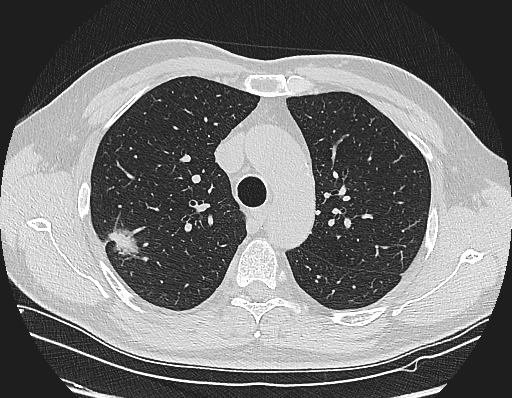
CT of the lungs, axial image at the level of the upper lung zones, lung window (level -450, width 1500 HU).
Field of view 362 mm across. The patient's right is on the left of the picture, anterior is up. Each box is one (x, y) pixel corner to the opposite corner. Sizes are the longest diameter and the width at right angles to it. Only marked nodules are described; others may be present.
This slice shows a solid nodule of about 26 by 20 mm in the upper zone of the right lung. Position: (110, 229) to (140, 256).